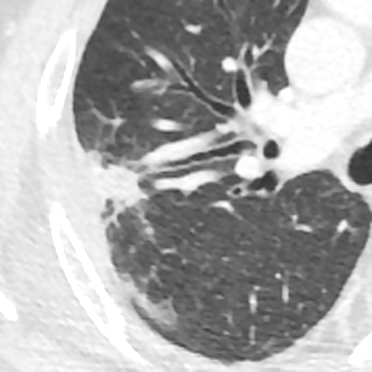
CT of the lungs, enlarged axial image, lung window settings.
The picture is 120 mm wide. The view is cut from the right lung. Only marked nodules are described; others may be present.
Findings: Solid lung mass in the right lung, about 26 x 18 mm.